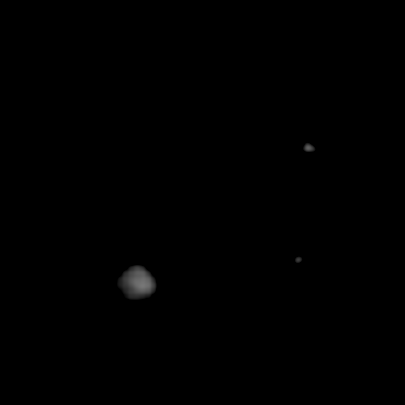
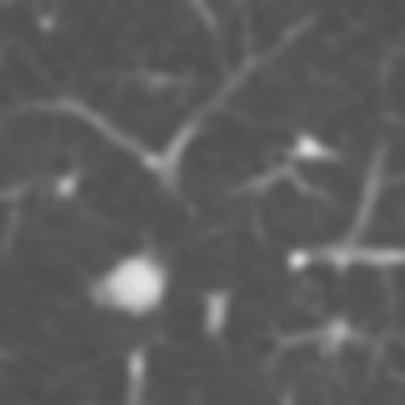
CT of the lungs, axial slice, magnified, mediastinal window, then lung window.
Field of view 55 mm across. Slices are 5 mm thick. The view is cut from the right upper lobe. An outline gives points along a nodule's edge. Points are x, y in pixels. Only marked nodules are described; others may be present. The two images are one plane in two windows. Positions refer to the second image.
Description: This slice shows a rounded pulmonary nodule of about 9 mm in the right upper lobe, away from the chest wall. Its edge follows 130,251 109,270 103,287 119,310 145,318 164,299 164,271.
Impression: Pulmonary nodule in the right upper lobe, 9 mm.